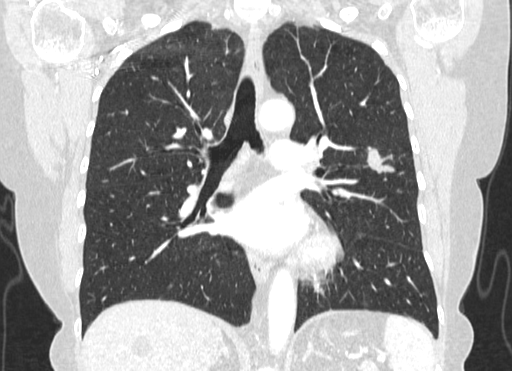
Thoracic CT, contrast-enhanced, coronal reformat, lung window.
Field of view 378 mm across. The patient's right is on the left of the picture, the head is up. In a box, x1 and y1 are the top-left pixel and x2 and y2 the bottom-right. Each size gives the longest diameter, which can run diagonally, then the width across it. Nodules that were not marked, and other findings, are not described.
A solid nodule is seen in the mid zone of the left lung; it measures about 2.1 x 1.2 cm on this plane. Position: x1=368 y1=150 x2=387 y2=171.